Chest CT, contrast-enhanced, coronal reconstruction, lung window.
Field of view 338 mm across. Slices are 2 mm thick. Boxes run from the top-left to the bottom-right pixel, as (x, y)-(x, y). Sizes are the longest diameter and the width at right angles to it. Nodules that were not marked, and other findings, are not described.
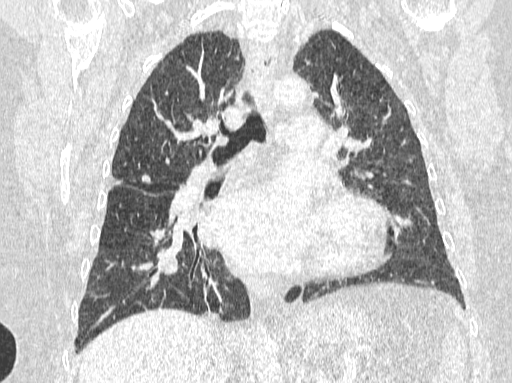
- Findings: Solid pulmonary nodule in the right mid zone, about 6 mm.
- Appearance: It is dense throughout, with no ground-glass part.
- Position: Its bounding box is (142, 174)-(149, 181).